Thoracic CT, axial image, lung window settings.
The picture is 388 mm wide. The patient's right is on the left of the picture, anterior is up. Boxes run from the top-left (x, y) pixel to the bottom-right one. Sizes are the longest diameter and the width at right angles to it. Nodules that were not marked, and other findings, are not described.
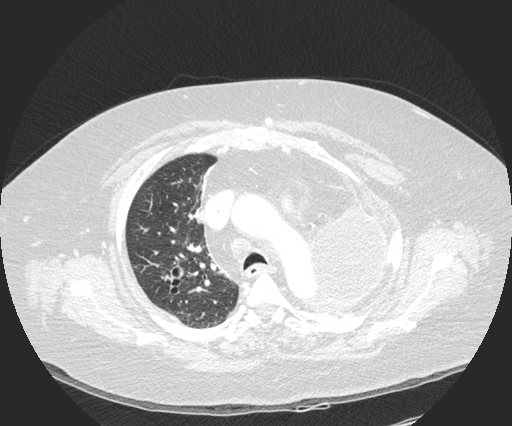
FINDINGS: Solid pulmonary nodule, about 9 by 5 mm. It is larger on the slices above. Its bounding box is (196, 211) to (202, 222).